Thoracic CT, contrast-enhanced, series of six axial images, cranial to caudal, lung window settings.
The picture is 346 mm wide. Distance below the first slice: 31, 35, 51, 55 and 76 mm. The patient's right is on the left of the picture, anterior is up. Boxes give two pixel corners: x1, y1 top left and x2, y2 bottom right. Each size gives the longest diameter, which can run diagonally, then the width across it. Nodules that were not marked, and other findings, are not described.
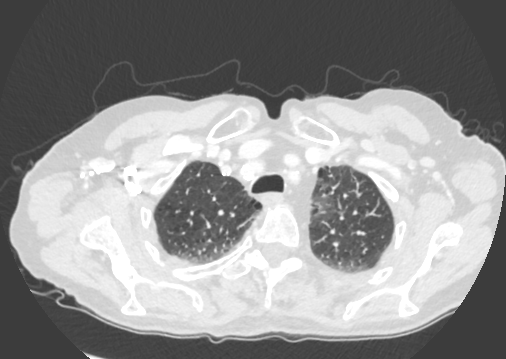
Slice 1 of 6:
No marked nodule on this slice.
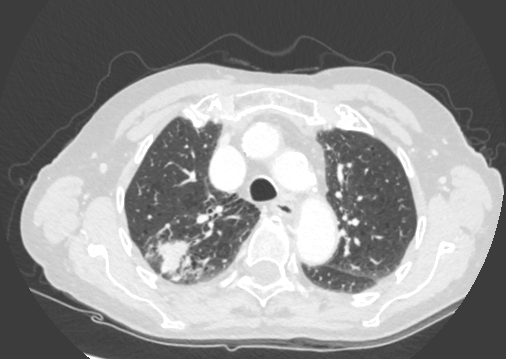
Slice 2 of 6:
There is a solid mass in the right upper lung, posteriorly, measuring about 2.6 x 2.0 cm. Position: x1=160 y1=242 x2=188 y2=273.
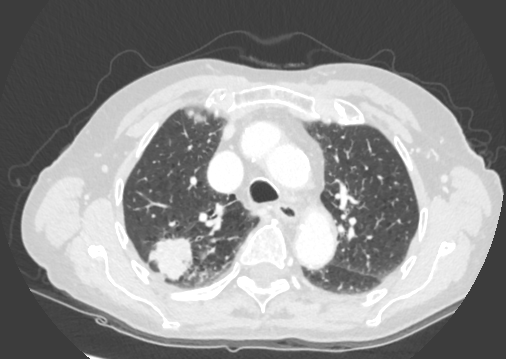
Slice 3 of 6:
At this level it is about 3.0 x 2.8 cm. It is of uniform soft-tissue density and hides the vessels within it. Its bounding box is x1=149 y1=239 x2=191 y2=279.
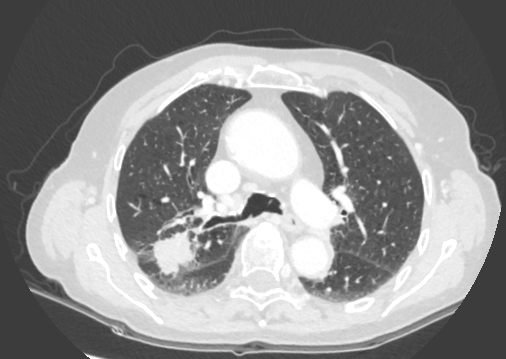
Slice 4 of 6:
It measures about 3.2 x 2.8 cm on this slice. Its bounding box is x1=155 y1=232 x2=194 y2=274.
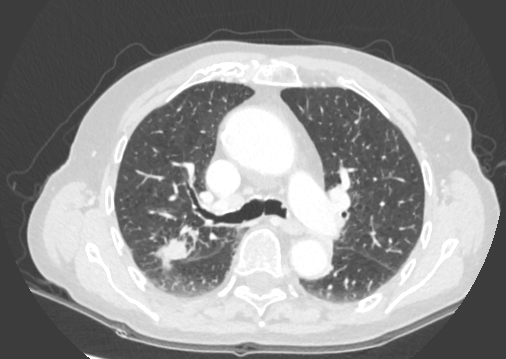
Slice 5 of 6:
About 2.3 x 1.8 cm here. Position: x1=155 y1=239 x2=187 y2=268.
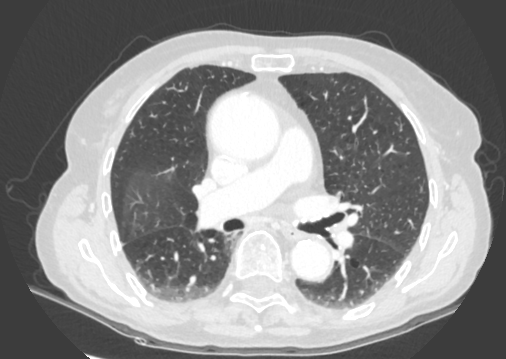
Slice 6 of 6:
No marked nodule on this slice.
IMPRESSION: Solid mass in the right upper zone, up to 3.2 cm on these images.